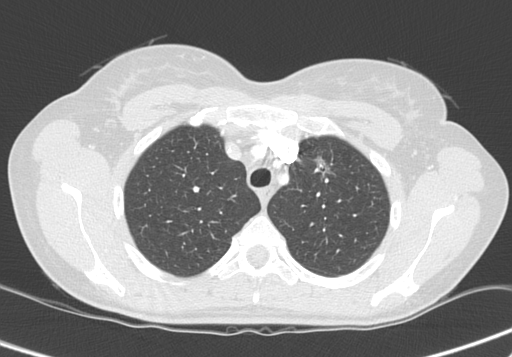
CT of the chest, contrast-enhanced, transverse slice at the level of the upper lung zones, lung window (level -600, width 1600 HU).
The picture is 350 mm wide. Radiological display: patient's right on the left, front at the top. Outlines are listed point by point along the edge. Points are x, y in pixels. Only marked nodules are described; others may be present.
Description: There is a nodule in the left upper lobe, anteriorly, measuring about 1.6 x 0.8 cm. Outline: 317,156 314,160 316,163 316,168 323,174 330,174 331,172 329,170 328,165 323,161 320,156.